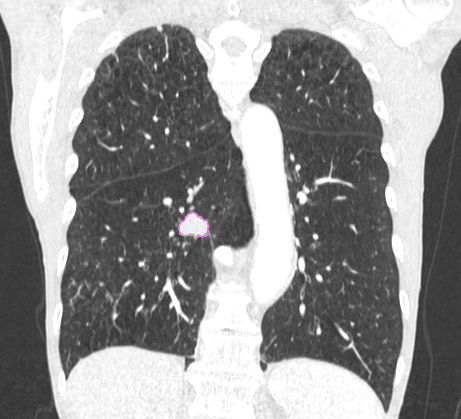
Thoracic CT, coronal reformat, lung window (level -600, width 1500 HU).
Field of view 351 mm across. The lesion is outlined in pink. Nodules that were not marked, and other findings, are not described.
There is a solid nodule in the right lung, measuring about 22 by 18 mm.